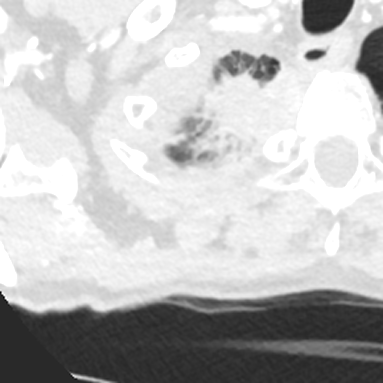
Thoracic CT, magnified transverse slice, lung window.
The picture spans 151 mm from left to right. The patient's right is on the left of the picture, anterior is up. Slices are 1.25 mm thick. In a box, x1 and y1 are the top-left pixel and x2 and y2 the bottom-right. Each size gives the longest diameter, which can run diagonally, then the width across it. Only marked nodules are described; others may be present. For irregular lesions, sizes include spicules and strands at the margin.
Mass in the lung, about 58 x 35 mm. Location on the image: x1=164 y1=67 x2=298 y2=155.